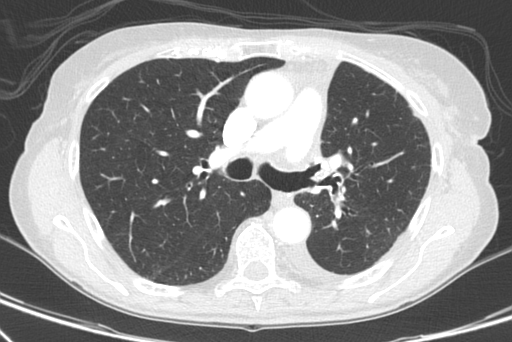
CT of the chest, six axial slices from top to bottom, lung window.
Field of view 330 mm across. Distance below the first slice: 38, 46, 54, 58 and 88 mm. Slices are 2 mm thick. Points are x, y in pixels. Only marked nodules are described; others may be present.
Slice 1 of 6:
No nodule is recorded at this level.
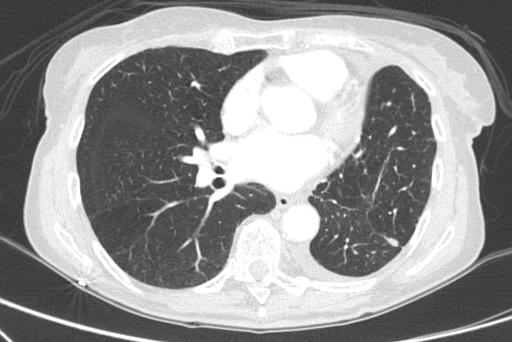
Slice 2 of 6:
A solid nodule is seen in the left lung, posterior; it measures about 10 by 6 mm on this slice. It lies at (394, 243).
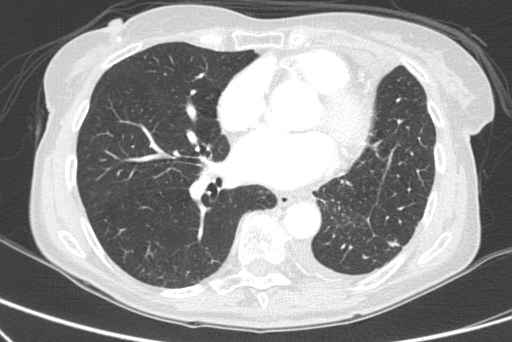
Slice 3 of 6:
At this level it is about 9 by 5 mm. Position: (392, 244).
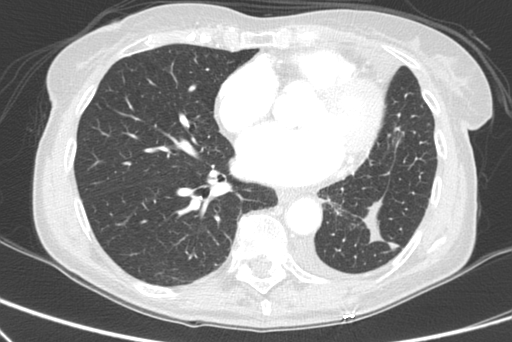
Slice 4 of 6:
The nodule measures about 8 by 5 mm here. It lies at (393, 247).
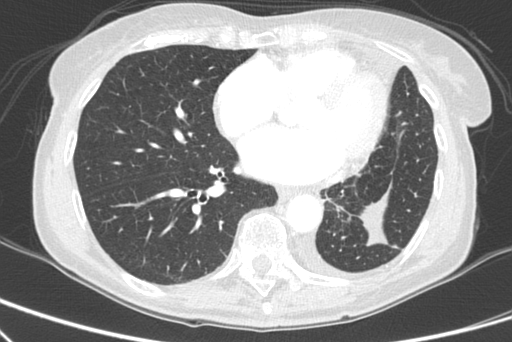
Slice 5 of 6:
About 4 by 2 mm here. Position: (395, 246).
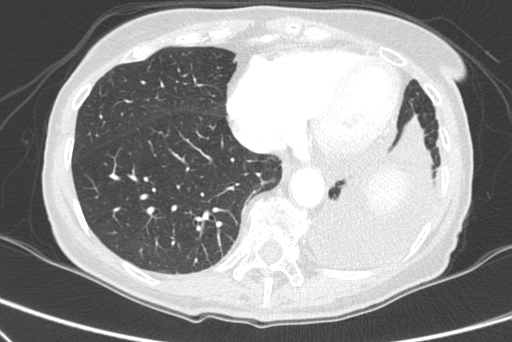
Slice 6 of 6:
No marked nodule on this slice.
IMPRESSION: Solid nodule in the left lung, up to 10 mm on these images.